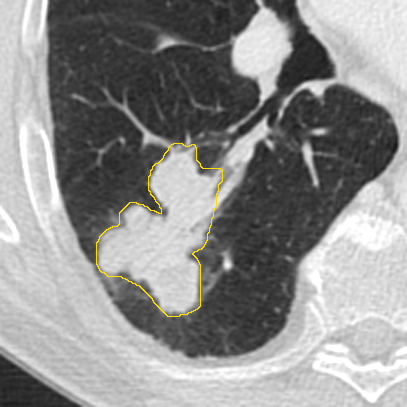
CT of the chest, enlarged transverse slice, lung window settings.
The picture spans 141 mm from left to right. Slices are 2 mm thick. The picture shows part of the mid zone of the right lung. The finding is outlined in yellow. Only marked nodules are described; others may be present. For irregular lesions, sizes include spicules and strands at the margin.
- Findings: This slice shows a solid mass of about 5.9 x 3.9 cm in the right mid lung, peripheral.
- Appearance: It is dense throughout, with no ground-glass part.